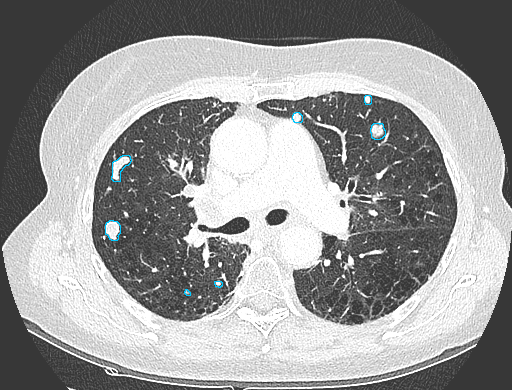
CT of the chest with intravenous contrast, axial image, lung window settings.
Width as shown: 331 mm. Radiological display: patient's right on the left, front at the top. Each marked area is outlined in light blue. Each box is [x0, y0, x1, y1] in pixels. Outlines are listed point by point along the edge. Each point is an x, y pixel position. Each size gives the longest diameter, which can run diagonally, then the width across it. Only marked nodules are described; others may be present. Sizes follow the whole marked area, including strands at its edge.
At least seven nodules are seen on this slice. (1) 13 by 10 mm pulmonary nodule in the right mid zone, peripheral, within [106, 221, 119, 239]. (2) Irregular nodule or cluster of touching nodules, 18 by 9 mm, in the right lung, subpleural, outline 128,156 123,156 113,163 112,178 114,180 119,180 119,171 130,160. (3) Pulmonary nodule, 4 by 2 mm, in the right mid zone, posterior, at (186, 292). (4) 4 mm pulmonary nodule in the right mid lung, posterior, away from the chest wall, within [215, 282, 221, 286]. (5) 6 mm pulmonary nodule in the left mid lung, anteriorly, against the mediastinum or hilum, within [293, 113, 301, 121]. (6) Pulmonary nodule, 5 mm, in the left mid zone, anteriorly, against the costal pleura, at (367, 99). (7) Pulmonary nodule, 10 by 10 mm, in the mid zone of the left lung, anterior, surrounded by aerated lung, within [371, 124, 384, 138].